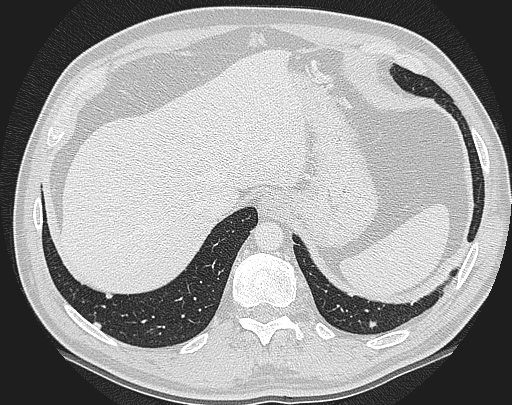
CT of the lungs with intravenous contrast, axial image, lung window (level -450, width 1500 HU).
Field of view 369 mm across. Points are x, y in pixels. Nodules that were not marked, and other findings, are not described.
FINDINGS: This slice shows three pulmonary nodules. (1) 6 by 4 mm pulmonary nodule in the right lower zone, posteriorly, abutting the pleura, at (97, 325). (2) 6 by 4 mm pulmonary nodule in the right lower lung, at (108, 296). (3) 6 mm solid pulmonary nodule in the left lower lobe, posterior, subpleural, at (372, 325).
Conclusion: Multiple pulmonary nodules in both lungs, up to 6 mm here.